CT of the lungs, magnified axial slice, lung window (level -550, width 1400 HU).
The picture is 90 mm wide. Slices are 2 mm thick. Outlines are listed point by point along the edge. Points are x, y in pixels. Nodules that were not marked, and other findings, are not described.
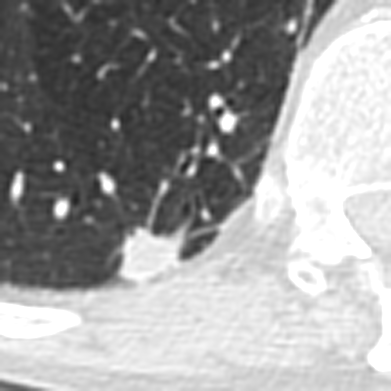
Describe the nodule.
There is a solid nodule in the lung, measuring about 1.9 x 1.2 cm.
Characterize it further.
It is dense throughout, with no ground-glass part.
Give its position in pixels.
Its outline runs through 187,233 181,228 175,235 138,229 123,245 117,274 124,281 146,281 168,270 183,255.